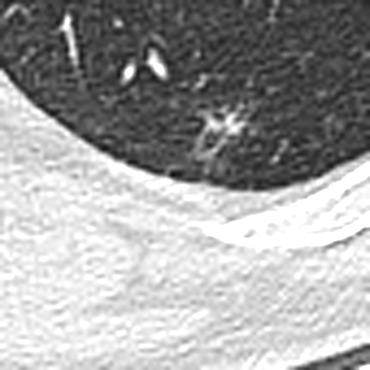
CT of the lungs, magnified transverse slice, lung window (level -550, width 1400 HU).
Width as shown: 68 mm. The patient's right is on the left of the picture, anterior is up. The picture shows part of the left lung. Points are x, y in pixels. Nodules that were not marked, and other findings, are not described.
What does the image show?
This slice shows a part-solid pulmonary nodule of about 0.7 x 0.5 cm in the left lung.
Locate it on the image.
Location on the image: (233, 125).